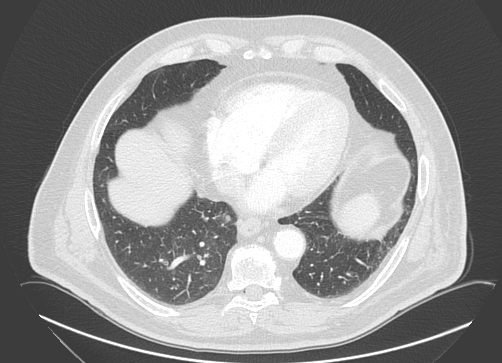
Chest CT with intravenous contrast, axial image, lung window settings.
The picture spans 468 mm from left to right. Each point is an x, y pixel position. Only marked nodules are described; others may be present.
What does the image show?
There is a nodule in the lower zone of the right lung, measuring about 6 mm.
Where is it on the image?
Location on the image: (228, 218).